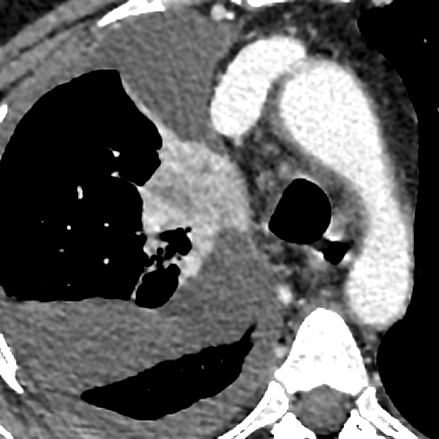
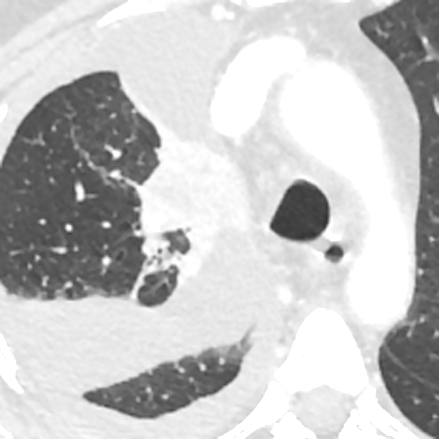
CT of the lungs, multiplanar views of a mass.
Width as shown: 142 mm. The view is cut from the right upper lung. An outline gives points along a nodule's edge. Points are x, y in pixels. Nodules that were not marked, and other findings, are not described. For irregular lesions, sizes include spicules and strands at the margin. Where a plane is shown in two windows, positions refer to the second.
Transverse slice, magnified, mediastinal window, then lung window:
A solid mass is seen in the right upper lung, against the mediastinum or hilum; it measures about 5.1 x 3.5 cm on this slice. It is of uniform soft-tissue density and hides the vessels within it. On the soft-tissue window it remains visible, about 100 HU. Outline: (160, 126) (160, 166) (136, 187) (151, 235) (145, 252) (165, 246) (161, 231) (189, 229) (182, 282) (221, 233) (250, 231) (244, 178) (229, 160) (199, 143) (178, 143) (169, 126).
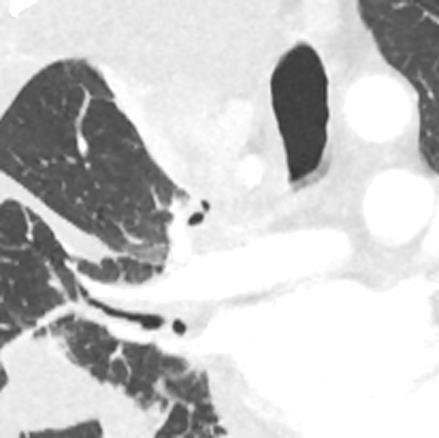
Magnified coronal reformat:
The mass measures about 5.5 x 3.4 cm here. Outline: (116, 90) (116, 103) (135, 120) (147, 150) (192, 196) (247, 196) (246, 188) (231, 181) (249, 131) (249, 108) (223, 110) (216, 106) (214, 91) (204, 86).
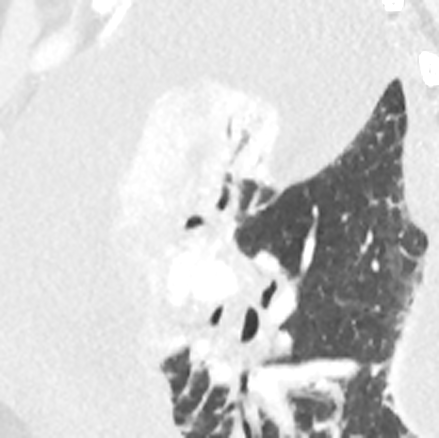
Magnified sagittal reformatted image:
The mass measures about 5.2 x 3.8 cm here. Its outline runs through (279, 119) (255, 114) (225, 83) (175, 86) (155, 103) (130, 177) (156, 178) (164, 196) (216, 196) (228, 172) (265, 174) (253, 155) (269, 157).
Conclusion: Solid mass in the right upper lung. It has a volume of about 28 mL and a craniocaudal extent of 37 mm. A lung mass over 3 cm is treated as cancer until proven otherwise and usually needs PET/CT and tissue sampling.